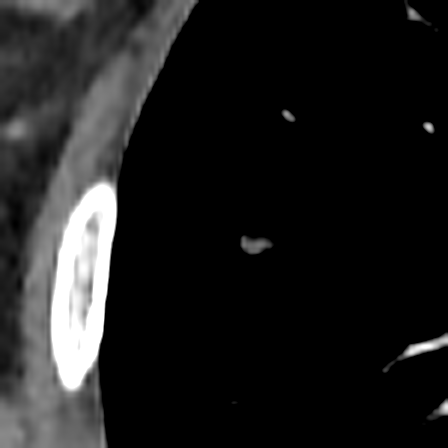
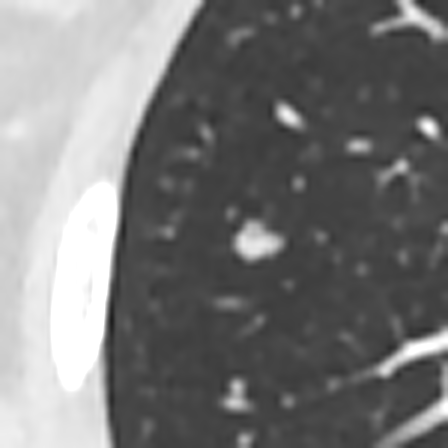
Chest CT, one nodule in several planes.
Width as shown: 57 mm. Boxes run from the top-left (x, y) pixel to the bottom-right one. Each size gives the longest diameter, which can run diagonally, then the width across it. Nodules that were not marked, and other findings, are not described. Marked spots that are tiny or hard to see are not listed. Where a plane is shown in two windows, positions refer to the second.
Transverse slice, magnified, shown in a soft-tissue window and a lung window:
There is a nodule in the lung, surrounded by aerated lung, measuring about 6 mm. Its bounding box is (239, 221) to (286, 262).
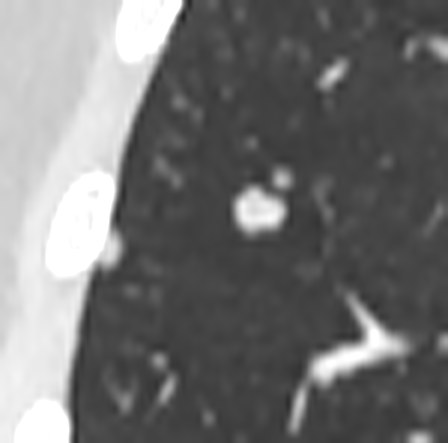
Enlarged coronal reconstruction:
At least two nodules are seen on this plane. (1) 4 mm nodule, within (106, 236) to (130, 265). (2) 7 mm nodule, within (236, 187) to (288, 235).
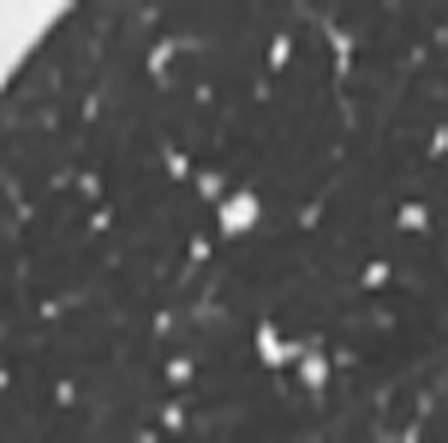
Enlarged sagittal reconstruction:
Two nodules are seen on this plane. (1) Nodule, 7 mm, within (218, 187) to (261, 235). (2) Nodule, 4 mm, within (305, 354) to (327, 383).
Impression: Multiple pulmonary nodules.